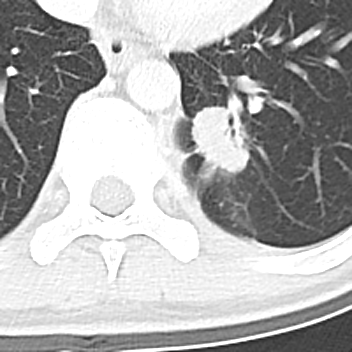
CT of the lungs, four magnified axial slices from top to bottom, lung window settings.
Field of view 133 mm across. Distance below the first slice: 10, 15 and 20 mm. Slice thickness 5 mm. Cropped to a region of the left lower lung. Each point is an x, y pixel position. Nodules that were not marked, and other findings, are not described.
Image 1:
There is a solid nodule in the lower zone of the left lung, measuring about 26 x 18 mm.
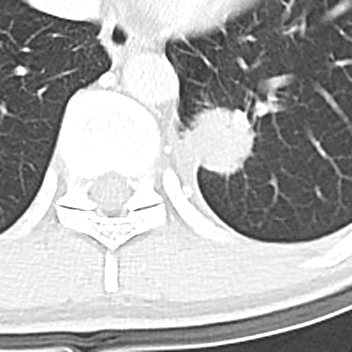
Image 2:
A solid nodule is seen in the left lower zone; it measures about 27 x 24 mm on this slice.
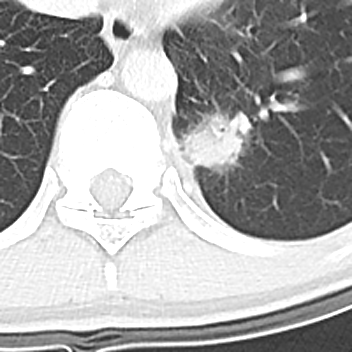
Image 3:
Solid nodule in the lower zone of the left lung, about 20 x 20 mm.
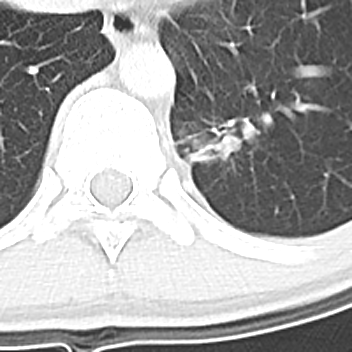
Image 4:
Two nodules are seen on this slice. (1) Solid nodule, 8 mm, in the left lower lung, at (231, 145). (2) Solid nodule, 8 x 6 mm, in the left lung, away from the chest wall, at (251, 130).
Conclusion: These slices show two nodules in the left lung.